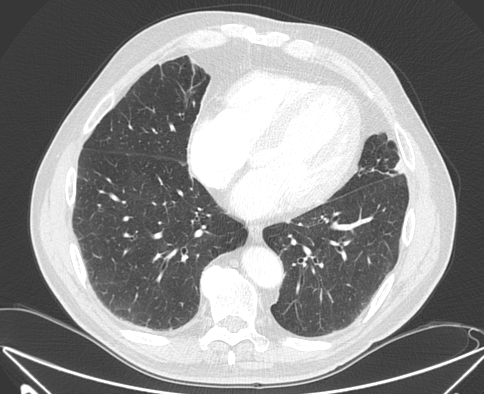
Thoracic CT with intravenous contrast, series of four axial images, cranial to caudal, lung window settings.
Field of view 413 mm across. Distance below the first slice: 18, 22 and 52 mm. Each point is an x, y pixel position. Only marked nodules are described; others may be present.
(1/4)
No marked nodule on this slice.
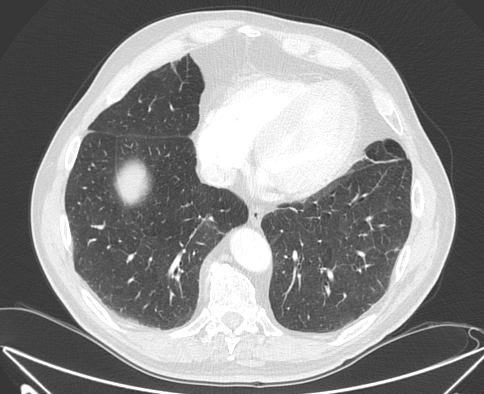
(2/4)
This slice shows a solid pulmonary nodule of about 0.5 x 0.3 cm in the left basal lung. This slice passes near its upper edge. It lies at (397, 249).
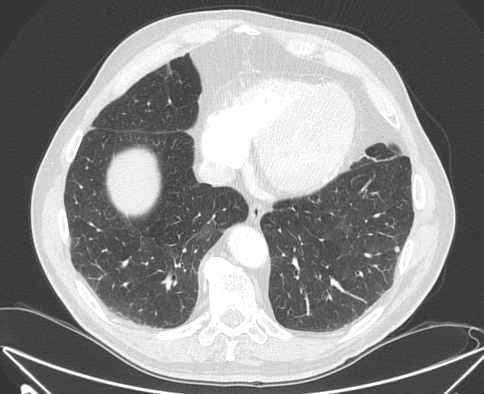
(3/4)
At this level it is about 0.5 x 0.4 cm. Location on the image: (397, 249).
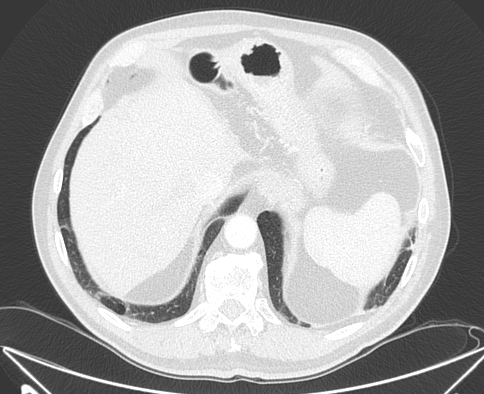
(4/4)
No marked nodule on this slice.
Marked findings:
Solid pulmonary nodule in the basal zone of the left lung, up to 0.5 cm on these images.